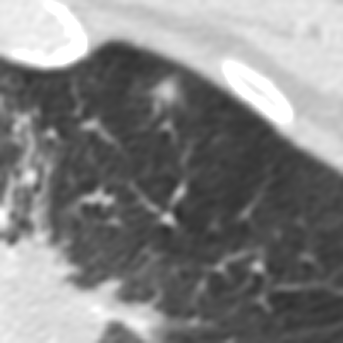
CT of the lungs, magnified axial image, lung window settings.
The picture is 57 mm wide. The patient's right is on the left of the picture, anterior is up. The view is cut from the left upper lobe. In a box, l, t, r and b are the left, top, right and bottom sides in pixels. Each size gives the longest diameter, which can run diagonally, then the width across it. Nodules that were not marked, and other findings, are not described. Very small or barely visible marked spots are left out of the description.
On this image: There is a pulmonary nodule in the left upper lobe, peripheral, measuring about 0.3 x 0.3 cm. It lies within l=161, t=79, r=177, b=98.